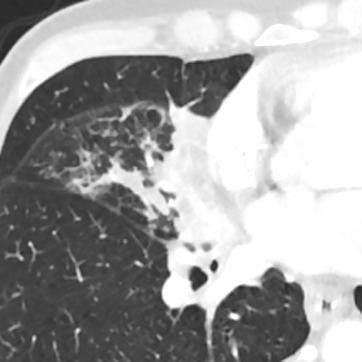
CT of the lungs, magnified axial image, lung window settings.
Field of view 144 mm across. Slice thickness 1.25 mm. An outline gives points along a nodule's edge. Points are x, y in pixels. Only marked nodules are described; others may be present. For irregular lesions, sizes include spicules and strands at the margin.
Description: A group of merging nodules or irregular mass is seen in the lung; it measures about 58 by 40 mm on this slice. Its edge follows 178,111 176,149 155,164 155,187 143,188 139,172 123,172 123,182 162,211 169,205 177,213 180,241 229,248 243,234 204,169 208,121.